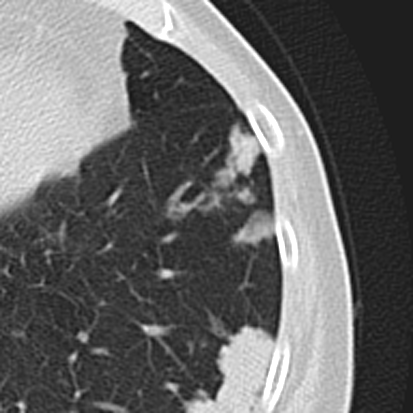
CT of the lungs, enlarged transverse slice, lung window.
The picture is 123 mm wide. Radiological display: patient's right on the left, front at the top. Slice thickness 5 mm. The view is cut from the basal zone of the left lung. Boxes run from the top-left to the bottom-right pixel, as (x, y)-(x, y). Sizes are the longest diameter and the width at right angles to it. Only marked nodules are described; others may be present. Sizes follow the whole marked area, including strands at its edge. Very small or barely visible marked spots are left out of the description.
On this image: This slice shows at least two nodules. (1) 2.1 x 1.1 cm irregular nodule or cluster of touching nodules in the basal zone of the left lung, within (213, 123)-(259, 188). (2) Solid nodule, 1.3 x 0.9 cm, in the left basal zone, within (239, 211)-(272, 244).
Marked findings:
Multiple pulmonary nodules, up to 2.1 cm here.